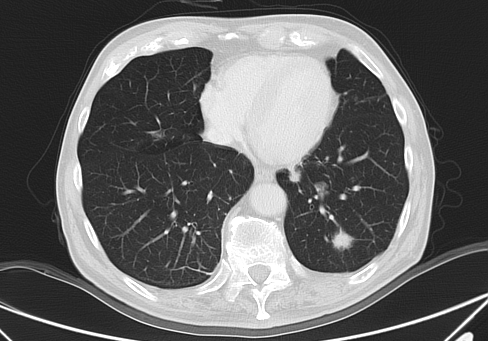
CT of the lungs, axial slice, lung window (level -450, width 1500 HU).
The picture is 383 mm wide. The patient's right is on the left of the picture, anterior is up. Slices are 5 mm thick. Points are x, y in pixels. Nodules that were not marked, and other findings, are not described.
- Findings: Three nodules are seen on this slice. (1) 11 by 11 mm nodule in the left lower lung, at (295, 175). (2) Nodule, 16 by 11 mm, in the left lower lung, surrounded by aerated lung, at (322, 188). (3) Nodule, 18 by 16 mm, in the lower zone of the left lung, posterior, surrounded by aerated lung, at (343, 241).
- Impression: Multiple pulmonary nodules in the left lung, up to 18 mm here.